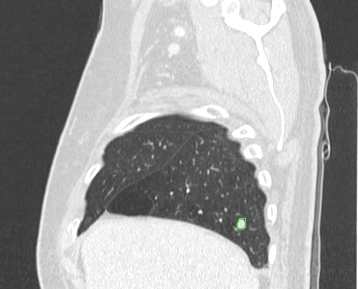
CT of the chest, contrast-enhanced, sagittal reformatted image, lung window settings.
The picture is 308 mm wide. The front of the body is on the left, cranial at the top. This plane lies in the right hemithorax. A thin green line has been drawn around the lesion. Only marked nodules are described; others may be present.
There is a solid nodule in the right lower lobe, posteriorly, measuring about 0.8 x 0.6 cm. It is of uniform soft-tissue density and hides the vessels within it.